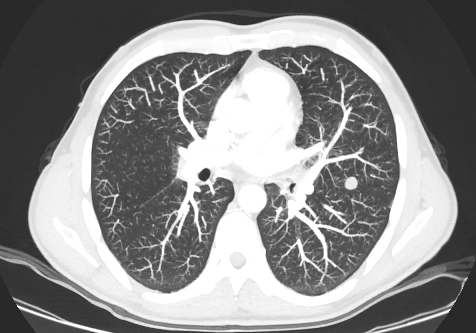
CT of the chest, contrast-enhanced, 10 mm axial MIP, lung window.
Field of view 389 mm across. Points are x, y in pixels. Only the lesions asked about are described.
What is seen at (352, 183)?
Rounded solid nodule in the mid zone of the left lung, about 12 x 11 mm.